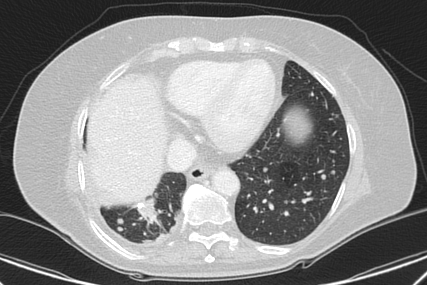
CT of the chest with intravenous contrast, transverse slice, lung window (level -450, width 1500 HU).
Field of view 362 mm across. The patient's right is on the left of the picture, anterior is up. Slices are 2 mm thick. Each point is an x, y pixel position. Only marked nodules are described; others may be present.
FINDINGS: Eight nodules are seen on this slice. (1) Nodule, 0.2 x 0.2 cm, in the lower zone of the left lung, posteriorly, away from the chest wall, at (262, 212). (2) Nodule, 0.5 x 0.5 cm, in the left lower lung, surrounded by aerated lung, at (265, 170). (3) 0.8 x 0.4 cm nodule in the lower zone of the left lung, surrounded by aerated lung, at (278, 135). (4) 0.4 x 0.4 cm nodule in the left lower zone, posterior, away from the chest wall, at (286, 202). (5) Nodule, 0.4 x 0.3 cm, in the left lower zone, anterior, peripheral, at (312, 94). (6) 0.6 x 0.5 cm nodule in the left lower lung, at (323, 177). (7) Nodule, 0.5 x 0.4 cm, in the left lower zone, peripheral, at (333, 172). (8) 0.4 x 0.4 cm nodule in the lower zone of the left lung, at (337, 115).
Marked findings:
Eight pulmonary nodules in the left lung, the largest 0.8 cm on this slice.